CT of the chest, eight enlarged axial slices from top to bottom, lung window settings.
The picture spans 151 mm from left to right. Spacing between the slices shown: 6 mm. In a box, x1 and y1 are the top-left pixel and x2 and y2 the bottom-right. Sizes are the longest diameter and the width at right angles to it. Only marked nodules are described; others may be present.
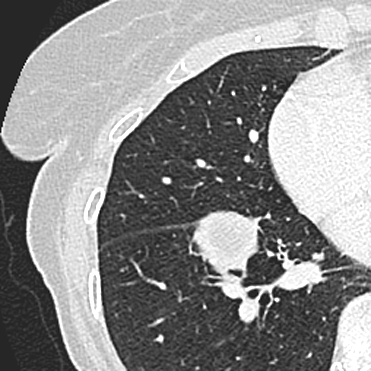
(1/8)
A solid mass is seen in the lung; it measures about 27 by 25 mm on this slice. It is larger on the slices below. Its bounding box is x1=193 y1=213 x2=259 y2=273.
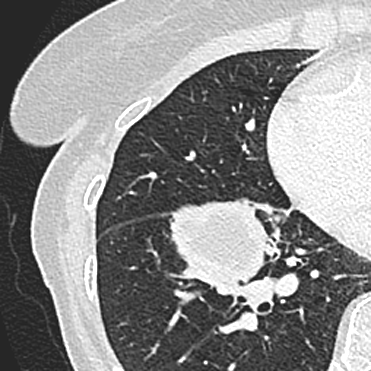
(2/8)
There is a solid mass in the lung, measuring about 43 by 36 mm. Position: x1=168 y1=200 x2=266 y2=284.
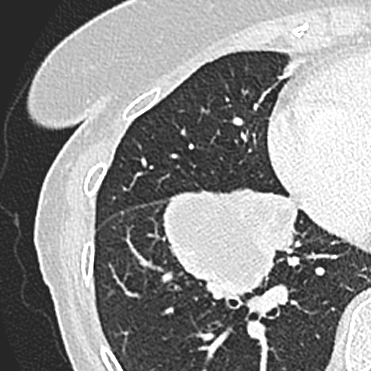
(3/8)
There is a solid mass in the lung, measuring about 55 by 45 mm. It is of uniform soft-tissue density and hides the vessels within it. Location on the image: x1=164 y1=188 x2=296 y2=296.
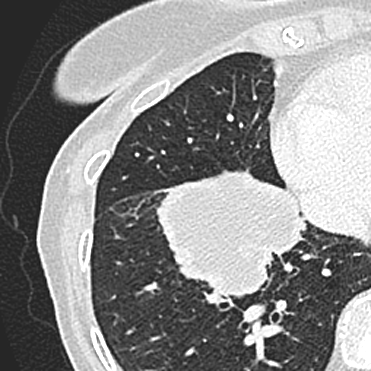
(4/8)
Solid mass in the lung, about 59 by 51 mm. Location on the image: x1=158 y1=169 x2=301 y2=296.
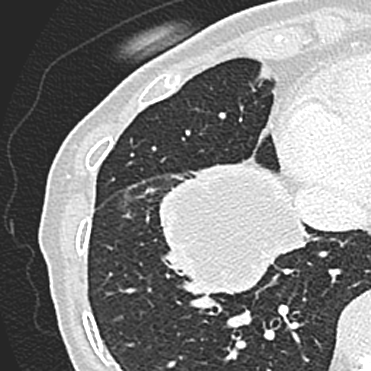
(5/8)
This slice shows a solid mass of about 61 by 58 mm in the lung. Position: x1=161 y1=162 x2=306 y2=294.
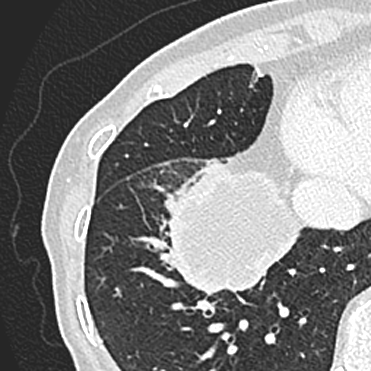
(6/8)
A solid mass is seen in the lung; it measures about 57 by 54 mm on this slice. Location on the image: x1=165 y1=164 x2=301 y2=294.
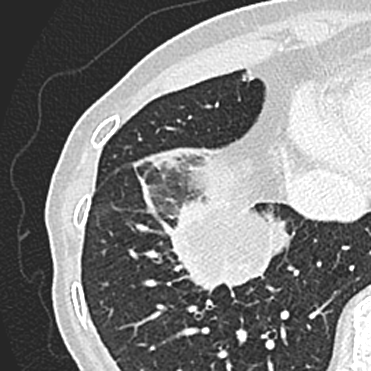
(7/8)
There is a solid mass in the lung, measuring about 50 by 39 mm. Position: x1=167 y1=196 x2=288 y2=290.
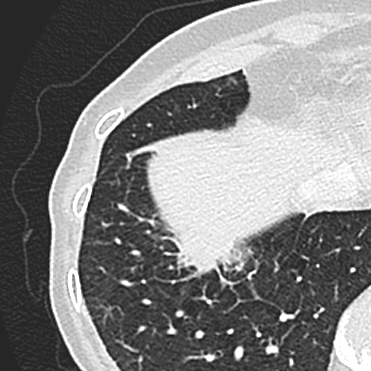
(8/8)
There is a solid mass in the lung, measuring about 25 by 18 mm. This slice passes near its lower edge. It lies within x1=178 y1=235 x2=233 y2=271.
Impression: Solid mass in the lung, up to 61 mm on these images.